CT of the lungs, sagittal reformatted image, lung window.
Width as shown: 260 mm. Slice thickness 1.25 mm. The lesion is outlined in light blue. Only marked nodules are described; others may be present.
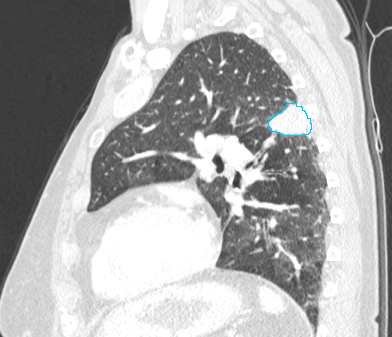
Description: There is a solid nodule in the upper zone, posteriorly, measuring about 28 by 21 mm. It is of uniform soft-tissue density and hides the vessels within it.